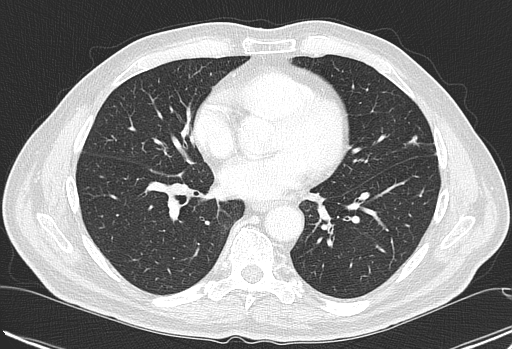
CT of the chest, an overview slice, then enlarged views.
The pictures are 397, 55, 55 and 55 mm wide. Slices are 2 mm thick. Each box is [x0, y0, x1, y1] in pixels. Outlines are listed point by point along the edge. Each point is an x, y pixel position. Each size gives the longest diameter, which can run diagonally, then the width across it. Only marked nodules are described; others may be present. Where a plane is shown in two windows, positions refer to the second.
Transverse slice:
This slice shows a solid nodule of about 8 by 4 mm in the left lung. It lies within [409, 136, 417, 143].
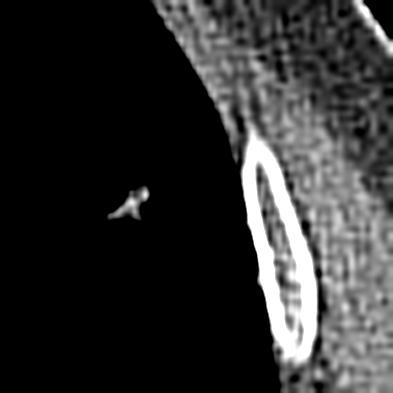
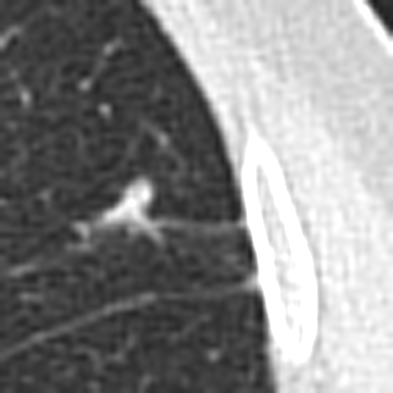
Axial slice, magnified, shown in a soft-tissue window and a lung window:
A solid nodule is seen in the left lung; it measures about 8 by 4 mm on this slice. It is dense throughout, with no ground-glass part. Outline: 153,190 146,183 130,189 106,224 140,220.
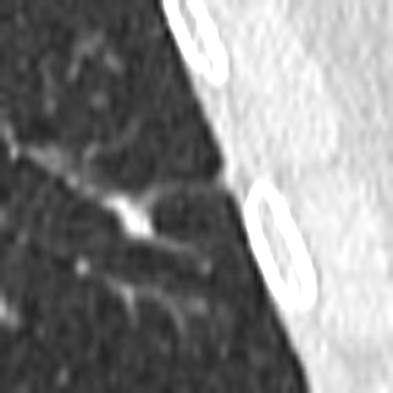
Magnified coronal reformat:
Solid nodule in the left lung, about 6 mm. Outline: 126,208 126,232 138,242 155,241 152,210.
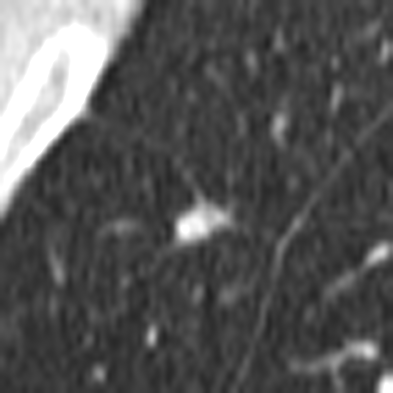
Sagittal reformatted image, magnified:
This plane shows a solid nodule of about 6 mm in the left lung. It lies within [179, 207, 218, 242].
IMPRESSION: Solid nodule in the left lung. It is 8 by 4 mm at its widest and spans 5 mm craniocaudally.